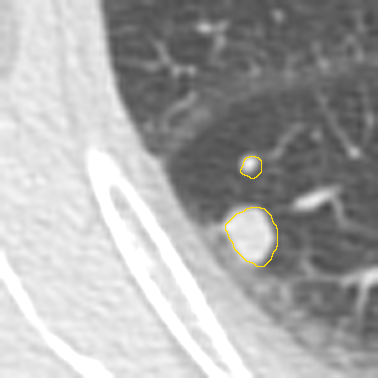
Chest CT, transverse slice, magnified, lung window.
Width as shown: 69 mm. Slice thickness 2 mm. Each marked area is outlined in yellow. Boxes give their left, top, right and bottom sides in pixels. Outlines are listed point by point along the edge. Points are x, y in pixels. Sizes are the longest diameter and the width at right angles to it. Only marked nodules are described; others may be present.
- Findings: This slice shows two pulmonary nodules. (1) Nodule, 0.4 x 0.3 cm, within left=242, top=158, right=259, bottom=176. (2) 1.0 x 0.8 cm solid nodule, outline (247, 210) (227, 229) (247, 259) (263, 264) (274, 248) (275, 229) (263, 210).
- Impression: Multiple pulmonary nodules, up to 1.0 cm here.